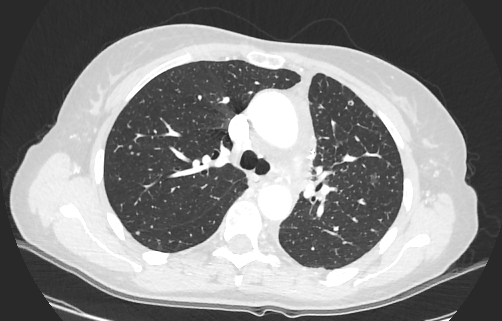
Thoracic CT, transverse slice, lung window settings.
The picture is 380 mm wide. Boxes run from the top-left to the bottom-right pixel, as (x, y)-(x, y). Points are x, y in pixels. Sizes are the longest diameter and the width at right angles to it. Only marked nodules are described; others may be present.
{"findings": "This slice shows at least five nodules. (1) Cluster of touching nodules or irregular nodule, 9 x 3 mm, in the right lung, at (131, 146). (2) Nodule, 5 mm, in the right lung, posteriorly, subpleural, at (137, 233). (3) Nodule, 3 mm, in the right lung, posteriorly, at (152, 227). (4) Nodule, 5 mm, in the left lung, anteriorly, close to the pleura, within (348, 100)-(354, 105). (5) Nodule, 4 mm, in the left lung, anteriorly, in contact with the chest wall pleura, at (374, 115).", "impression": "Multiple pulmonary nodules in both lungs, up to 9 mm here."}